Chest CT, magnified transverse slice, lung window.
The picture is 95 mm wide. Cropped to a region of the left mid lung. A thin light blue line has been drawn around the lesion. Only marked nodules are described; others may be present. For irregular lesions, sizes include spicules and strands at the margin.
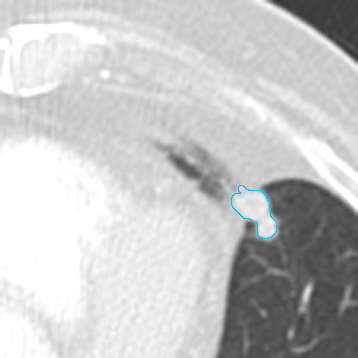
On this image: There is a solid pulmonary nodule in the left mid lung, measuring about 1.5 x 0.8 cm.